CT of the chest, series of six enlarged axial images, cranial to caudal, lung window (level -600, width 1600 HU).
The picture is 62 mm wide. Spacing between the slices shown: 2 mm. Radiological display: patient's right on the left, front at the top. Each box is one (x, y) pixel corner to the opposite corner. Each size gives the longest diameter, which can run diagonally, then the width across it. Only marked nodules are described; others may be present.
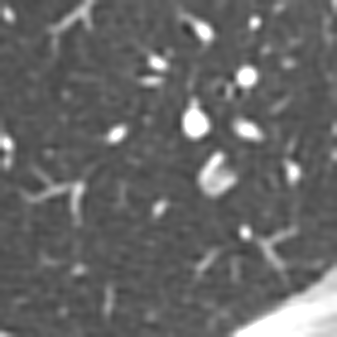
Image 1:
Solid nodule in the lung, about 0.6 x 0.4 cm. Location on the image: (207, 170) to (235, 196).
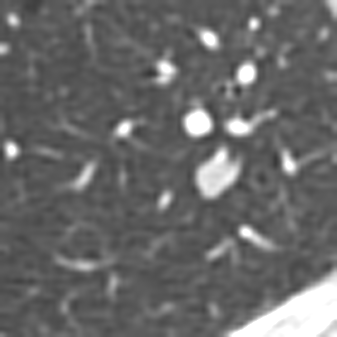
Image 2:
Solid nodule in the lung, surrounded by aerated lung, about 0.8 x 0.7 cm. It is of uniform soft-tissue density and hides the vessels within it. It lies within (198, 164) to (240, 201).
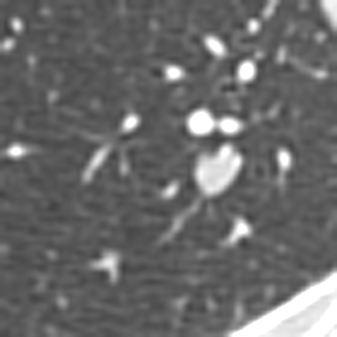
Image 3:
Solid nodule in the lung, away from the chest wall, about 0.8 x 0.7 cm. It lies within (202, 159) to (239, 196).
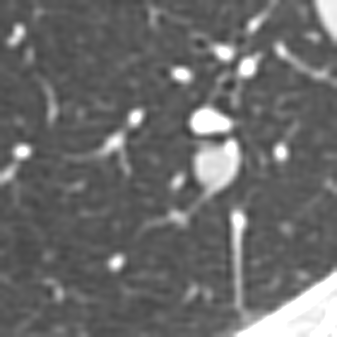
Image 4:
Solid nodule in the lung, surrounded by aerated lung, about 0.8 x 0.7 cm. Location on the image: (197, 154) to (235, 187).
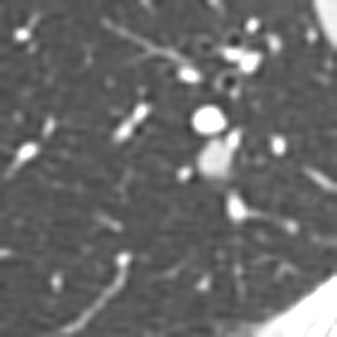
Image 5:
A solid nodule is seen in the lung; it measures about 0.6 x 0.5 cm on this slice. Its bounding box is (202, 144) to (233, 172).
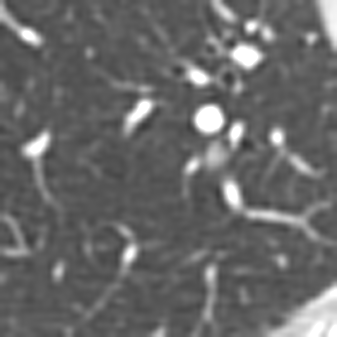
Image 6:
This slice shows a solid nodule of about 0.6 x 0.4 cm in the lung. Position: (207, 141) to (230, 172).
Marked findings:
Solid nodule in the lung, up to 0.8 cm on these images.